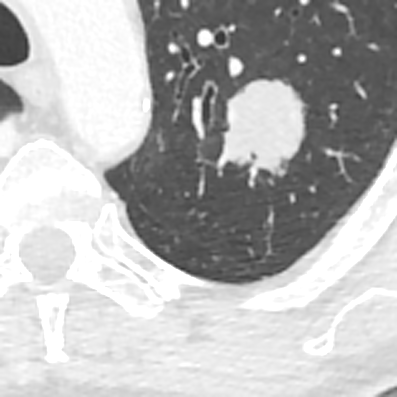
CT of the lungs, enlarged transverse slice, lung window settings.
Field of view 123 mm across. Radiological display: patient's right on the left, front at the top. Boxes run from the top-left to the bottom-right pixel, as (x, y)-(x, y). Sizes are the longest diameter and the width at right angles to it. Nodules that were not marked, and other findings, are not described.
There is a solid mass in the lung, measuring about 32 by 25 mm. It is larger on the slices above. It lies within (220, 81)-(302, 176).